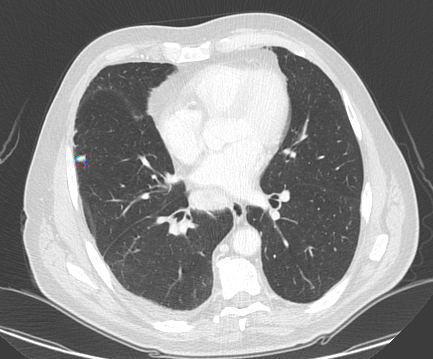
Chest CT with intravenous contrast, axial slice, lung window.
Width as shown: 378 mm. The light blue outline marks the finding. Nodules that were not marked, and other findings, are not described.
FINDINGS: A solid pulmonary nodule is seen in the right lung; it measures about 7 by 4 mm on this slice.